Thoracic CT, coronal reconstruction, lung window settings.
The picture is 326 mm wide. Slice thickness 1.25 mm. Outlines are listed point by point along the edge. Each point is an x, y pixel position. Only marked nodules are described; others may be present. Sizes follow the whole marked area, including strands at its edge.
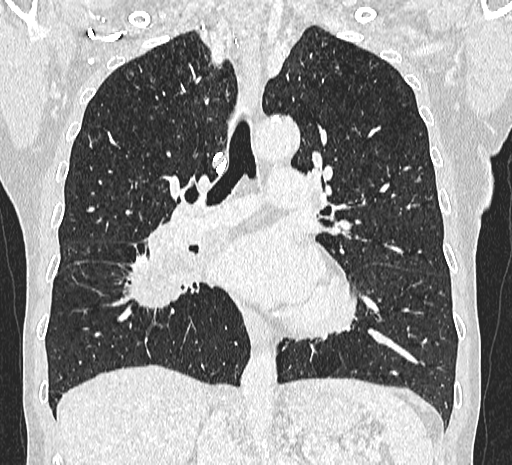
{"findings": "Group of merging nodules or irregular mass in the right lung, about 74 x 48 mm.", "position": "226,241 175,241 178,226 166,222 150,236 148,264 131,271 125,297 162,309 177,299 185,278 205,273 210,257 200,253 219,252."}